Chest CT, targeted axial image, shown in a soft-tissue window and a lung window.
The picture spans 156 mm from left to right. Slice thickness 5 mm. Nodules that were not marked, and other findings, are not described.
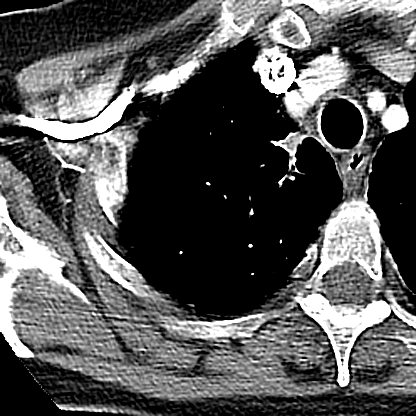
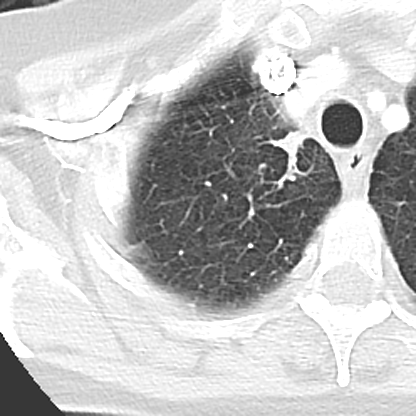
Description: A solid lesion is seen in the lung, against the mediastinum or hilum; it measures about 14 x 9 mm on this slice.
Impression: Solid lesion in the lung, 14 mm.